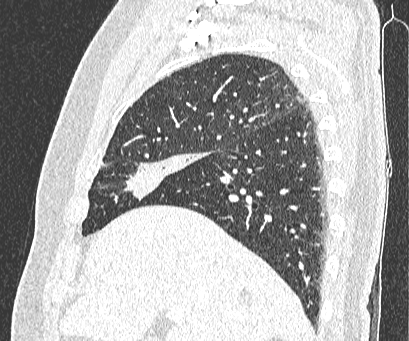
CT of the chest, sagittal reconstruction, lung window.
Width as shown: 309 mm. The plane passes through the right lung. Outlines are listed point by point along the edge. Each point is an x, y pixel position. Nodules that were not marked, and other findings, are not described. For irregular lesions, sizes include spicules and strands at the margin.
There is a solid mass in the mid zone of the right lung, measuring about 62 x 24 mm. It is dense throughout, with no ground-glass part. Its outline runs through 200,154 184,154 154,164 141,164 141,171 139,170 127,181 127,189 134,191 135,198 145,196 163,176 200,158.